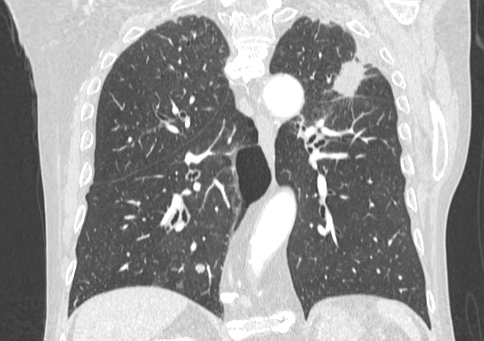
Chest CT, contrast-enhanced, coronal reformatted image, lung window settings.
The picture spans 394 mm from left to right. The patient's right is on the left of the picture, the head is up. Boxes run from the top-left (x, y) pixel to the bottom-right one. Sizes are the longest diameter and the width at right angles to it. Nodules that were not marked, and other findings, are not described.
There is a solid nodule in the basal zone of the right lung, measuring about 7 mm. It is dense throughout, with no ground-glass part. Its bounding box is (196, 265) to (203, 271).